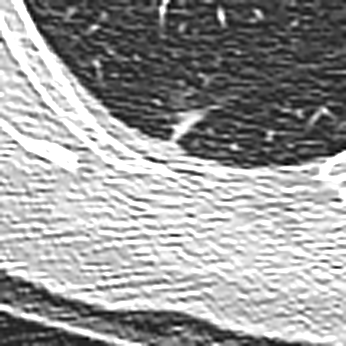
Thoracic CT, five enlarged axial slices from top to bottom, lung window (level -500, width 1500 HU).
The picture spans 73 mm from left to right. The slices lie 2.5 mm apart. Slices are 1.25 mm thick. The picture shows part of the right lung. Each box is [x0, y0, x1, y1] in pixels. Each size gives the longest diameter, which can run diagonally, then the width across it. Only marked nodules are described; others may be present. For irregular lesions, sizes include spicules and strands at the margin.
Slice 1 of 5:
A solid nodule is seen in the right lung; it measures about 9 x 5 mm on this slice. It is larger on the slices below. Location on the image: [176, 109, 204, 142].
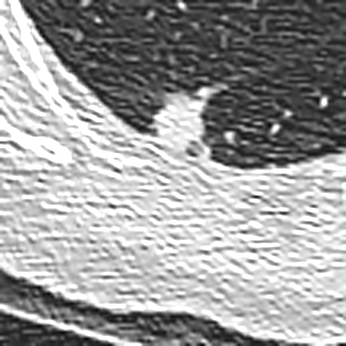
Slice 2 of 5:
There is an irregularly shaped solid nodule in the right lung, against the costal pleura, measuring about 18 x 15 mm. It lies within [151, 83, 222, 156].
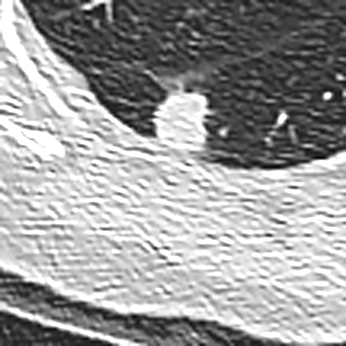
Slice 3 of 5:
There is a solid nodule in the right lung, in contact with the chest wall pleura, measuring about 14 x 14 mm. It is dense throughout, with no ground-glass part. Its bounding box is [151, 93, 207, 153].
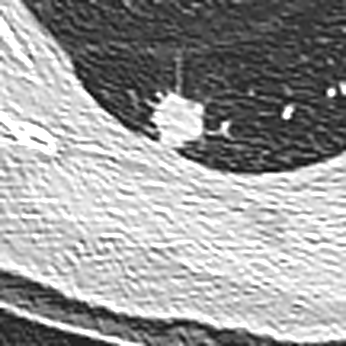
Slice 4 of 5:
This slice shows a solid nodule of about 12 x 11 mm in the right lung. It lies within [154, 93, 204, 150].
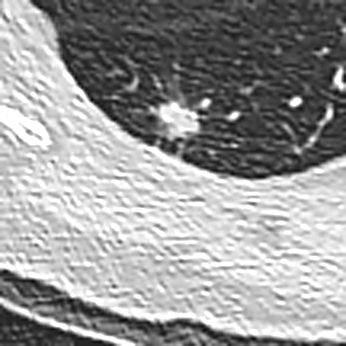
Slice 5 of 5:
A solid nodule is seen in the right lung; it measures about 10 x 8 mm on this slice. It is larger on the slices above. It lies within [160, 103, 201, 143].
Conclusion: Solid nodule in the right lung, up to 18 mm on these images.